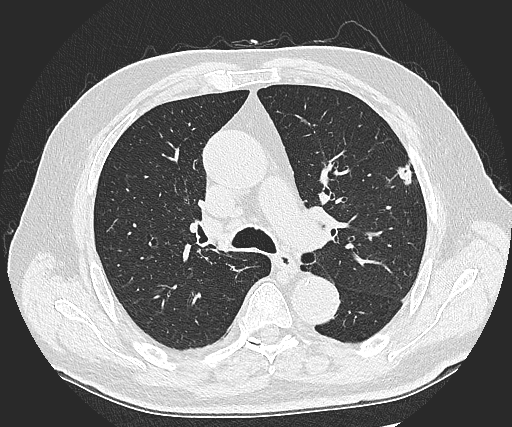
CT of the chest, an overview slice, then enlarged views.
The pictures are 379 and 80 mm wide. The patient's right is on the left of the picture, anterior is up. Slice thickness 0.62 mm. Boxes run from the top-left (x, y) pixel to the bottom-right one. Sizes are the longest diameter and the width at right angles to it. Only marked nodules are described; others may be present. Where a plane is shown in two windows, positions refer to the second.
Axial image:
A solid nodule is seen in the left lung; it measures about 16 by 11 mm on this slice. Its bounding box is (396, 166) to (412, 184).
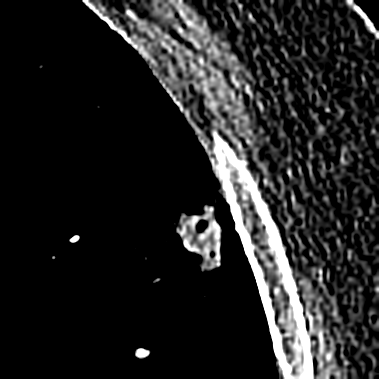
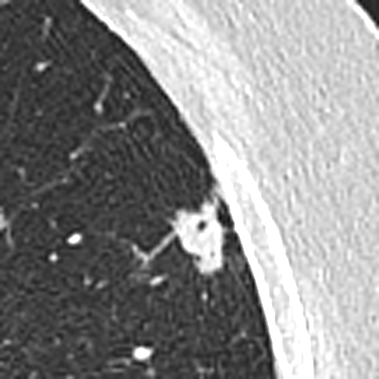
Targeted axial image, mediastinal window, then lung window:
There is a solid nodule in the left lung, measuring about 16 by 11 mm. On the soft-tissue window it remains visible, about 50 HU. Its bounding box is (168, 207) to (227, 273).
IMPRESSION: Solid nodule in the left lung, up to 16 mm on these images.